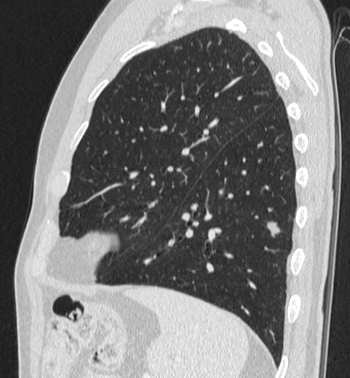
Thoracic CT, sagittal reformatted image, lung window.
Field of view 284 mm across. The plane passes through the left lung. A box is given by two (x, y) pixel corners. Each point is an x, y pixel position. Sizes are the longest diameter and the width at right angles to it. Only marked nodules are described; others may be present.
FINDINGS: There are two pulmonary nodules on this plane. (1) 5 mm nodule in the left mid zone, at (222, 190). (2) Solid nodule, 13 x 9 mm, in the left lower lobe, posterior, within (267, 221)-(280, 234).
Conclusion: Multiple pulmonary nodules, up to 13 mm here.